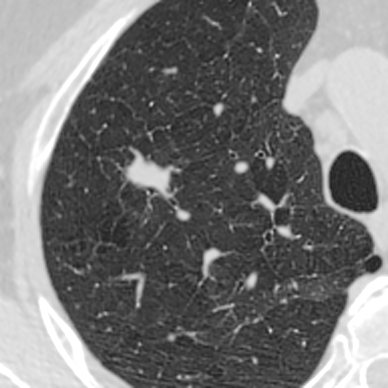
CT of the lungs, five magnified axial slices from top to bottom, lung window settings.
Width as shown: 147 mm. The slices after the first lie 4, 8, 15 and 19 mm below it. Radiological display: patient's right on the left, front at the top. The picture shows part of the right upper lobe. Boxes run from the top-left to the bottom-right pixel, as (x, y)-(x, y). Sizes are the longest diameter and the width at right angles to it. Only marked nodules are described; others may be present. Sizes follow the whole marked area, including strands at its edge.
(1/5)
Solid pulmonary nodule in the right upper lobe, about 21 by 16 mm. Position: (125, 153)-(172, 198).
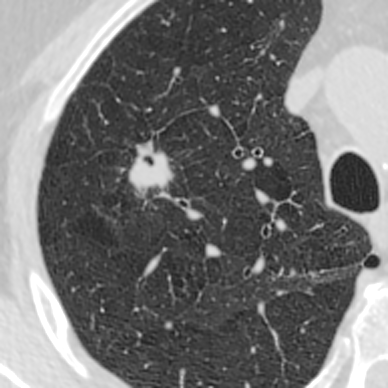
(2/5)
The pulmonary nodule measures about 20 by 16 mm here. Its bounding box is (129, 141)-(172, 190).
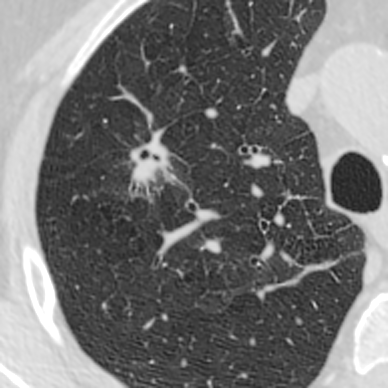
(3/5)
At this level it is about 22 by 14 mm. Its bounding box is (129, 131)-(170, 184).
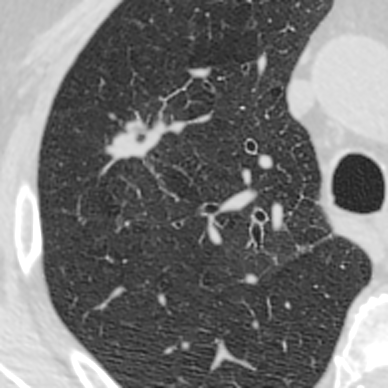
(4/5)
The pulmonary nodule measures about 25 by 14 mm here. Location on the image: (107, 121)-(168, 158).
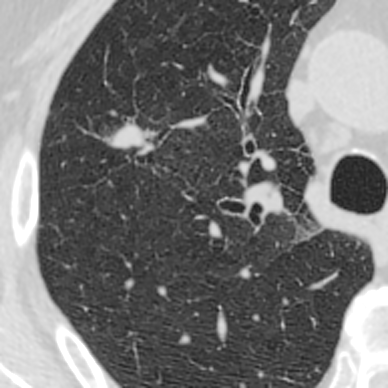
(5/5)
At this level it is about 12 by 10 mm. It is larger on the slices above. It lies within (113, 125)-(144, 146).
Impression: Solid pulmonary nodule in the right upper lobe, up to 25 mm on these images.